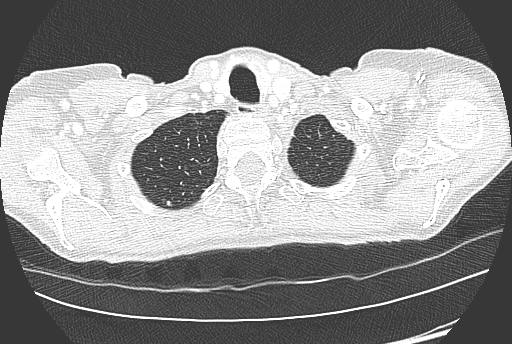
Thoracic CT, contrast-enhanced, an overview slice, then enlarged views.
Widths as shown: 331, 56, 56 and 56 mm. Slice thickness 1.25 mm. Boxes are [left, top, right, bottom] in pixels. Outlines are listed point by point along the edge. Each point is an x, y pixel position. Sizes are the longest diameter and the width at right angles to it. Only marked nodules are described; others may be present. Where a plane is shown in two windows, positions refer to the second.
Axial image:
A nodule is seen in the apical zone of the right lung, posteriorly; it measures about 0.4 x 0.4 cm on this slice. Position: (169, 203).
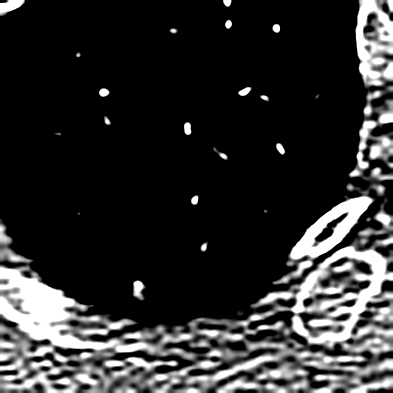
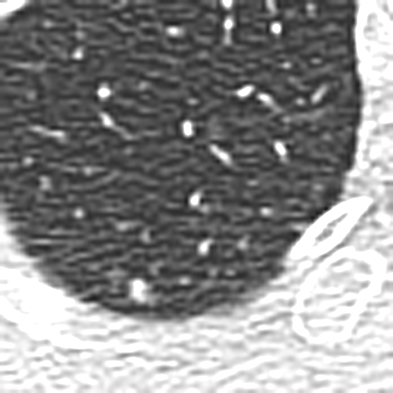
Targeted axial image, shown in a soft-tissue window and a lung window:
There is a nodule in the lung, measuring about 0.4 x 0.4 cm. Location on the image: [131, 276, 153, 302].
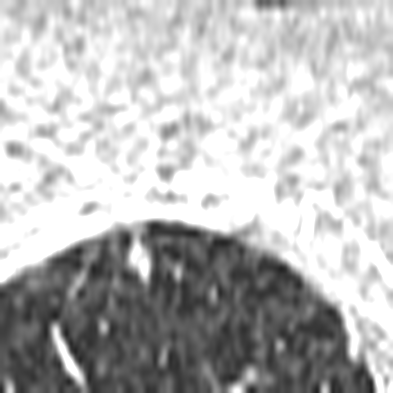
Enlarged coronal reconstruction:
This plane shows a nodule of about 0.6 x 0.4 cm in the lung. Location on the image: [131, 236, 153, 278].
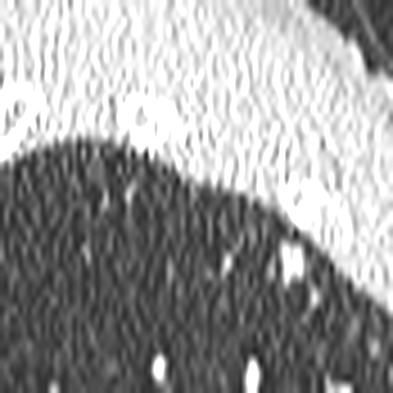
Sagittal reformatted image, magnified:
There is a nodule in the lung, measuring about 0.7 x 0.4 cm. Its edge follows 280,236 277,249 286,276 303,278 306,260 297,239.
Summary: Nodule in the right apical lung. It has a volume of about 60 mm³ and a craniocaudal extent of 6 mm.